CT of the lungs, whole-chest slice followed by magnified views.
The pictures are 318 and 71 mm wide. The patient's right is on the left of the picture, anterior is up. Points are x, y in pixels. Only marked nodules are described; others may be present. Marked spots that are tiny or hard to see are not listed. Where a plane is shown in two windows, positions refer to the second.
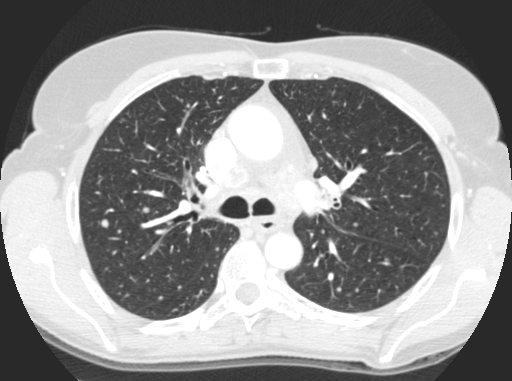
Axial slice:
Two nodules are seen on this slice. (1) Nodule, 6 mm, in the right lung, at (105, 224). (2) 4 mm nodule in the right lung, posterior, at (180, 288).
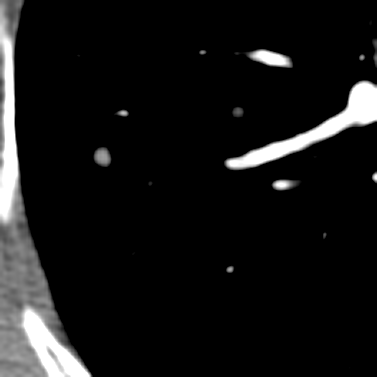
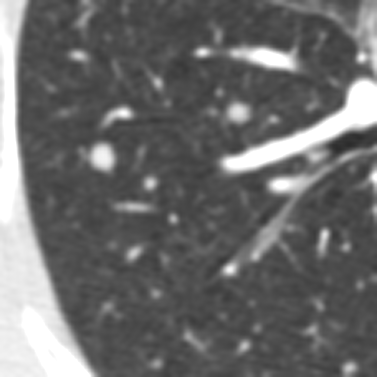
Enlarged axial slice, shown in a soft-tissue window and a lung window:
A nodule is seen in the lung; it measures about 6 mm on this slice. It lies at (104, 160).
Summary: Multiple pulmonary nodules in the right lung.